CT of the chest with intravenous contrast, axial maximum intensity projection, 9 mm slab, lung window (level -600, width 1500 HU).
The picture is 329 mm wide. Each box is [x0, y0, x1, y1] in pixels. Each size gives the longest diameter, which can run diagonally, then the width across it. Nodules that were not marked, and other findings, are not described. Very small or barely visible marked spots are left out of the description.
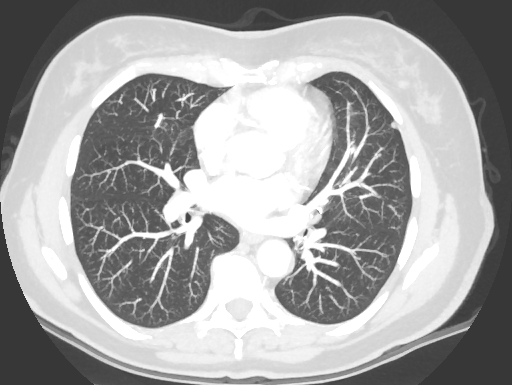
This projection shows a nodule of about 6 x 4 mm in the left mid zone, anteriorly. Location on the image: [391, 121, 398, 129].